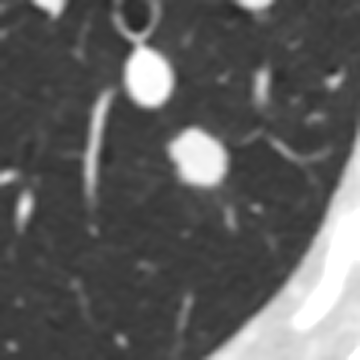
Thoracic CT, three magnified axial slices from top to bottom, lung window (level -550, width 1400 HU).
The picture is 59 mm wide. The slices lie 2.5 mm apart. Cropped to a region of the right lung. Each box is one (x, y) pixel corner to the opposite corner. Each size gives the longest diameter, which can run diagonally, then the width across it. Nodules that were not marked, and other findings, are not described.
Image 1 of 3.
A solid pulmonary nodule is seen in the right lung, away from the chest wall; it measures about 0.9 x 0.6 cm on this slice. It is dense throughout, with no ground-glass part. Position: (180, 135) to (220, 183).
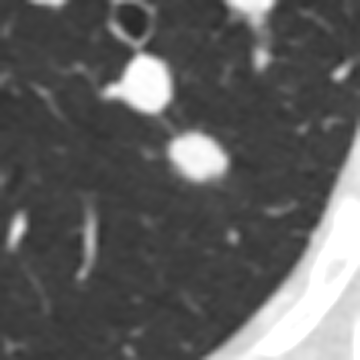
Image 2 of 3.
There is a solid pulmonary nodule in the right lung, surrounded by aerated lung, measuring about 0.8 x 0.6 cm. Location on the image: (176, 139) to (223, 175).
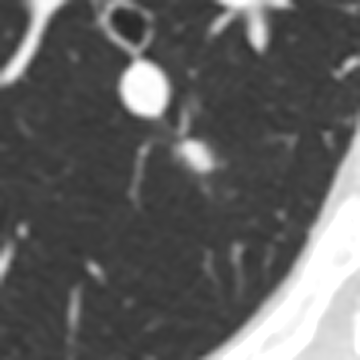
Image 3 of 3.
A solid pulmonary nodule is seen in the right lung; it measures about 0.7 x 0.5 cm on this slice. Its bounding box is (180, 143) to (212, 175).
Conclusion: Solid pulmonary nodule in the right lung, up to 0.9 cm on these images.